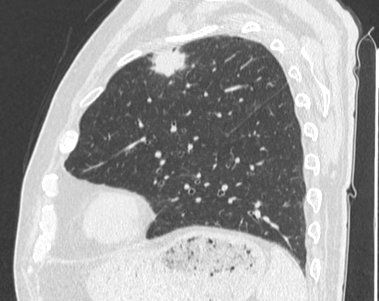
Thoracic CT, sagittal reconstruction, lung window.
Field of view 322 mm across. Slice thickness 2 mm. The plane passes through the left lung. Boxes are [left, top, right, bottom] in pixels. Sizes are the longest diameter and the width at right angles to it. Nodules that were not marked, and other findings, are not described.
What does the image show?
A solid lung mass is seen in the left upper lobe; it measures about 3.5 x 2.4 cm on this plane.
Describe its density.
It is of uniform soft-tissue density and hides the vessels within it.
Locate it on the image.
It lies within [148, 48, 188, 75].